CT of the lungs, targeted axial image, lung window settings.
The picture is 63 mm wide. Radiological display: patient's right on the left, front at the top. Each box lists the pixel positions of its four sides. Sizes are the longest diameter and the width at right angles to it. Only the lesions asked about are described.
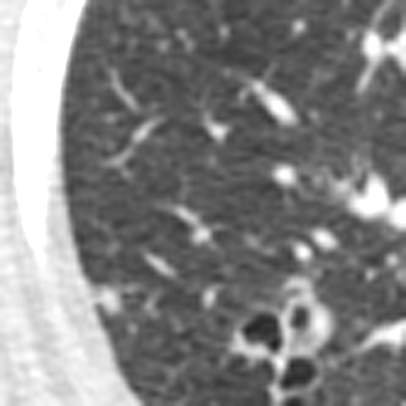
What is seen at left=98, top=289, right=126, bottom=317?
Nodule in the lung, against the costal pleura, about 6 by 3 mm.